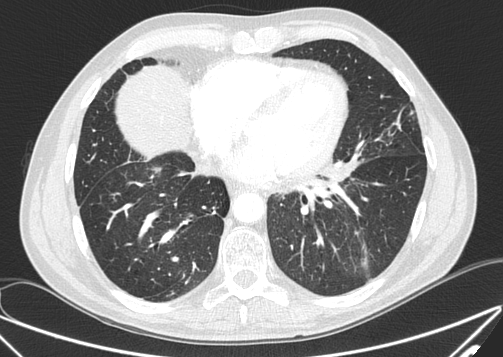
CT of the chest, contrast-enhanced, axial image, lung window settings.
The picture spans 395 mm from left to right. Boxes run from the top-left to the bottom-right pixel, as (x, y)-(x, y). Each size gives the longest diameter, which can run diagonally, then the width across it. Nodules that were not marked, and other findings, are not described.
FINDINGS: There is a nodule in the right lower lung, surrounded by aerated lung, measuring about 8 x 6 mm. It lies within (152, 167)-(162, 174).
Summary: Nodule in the lower zone of the right lung, 7 mm in average diameter.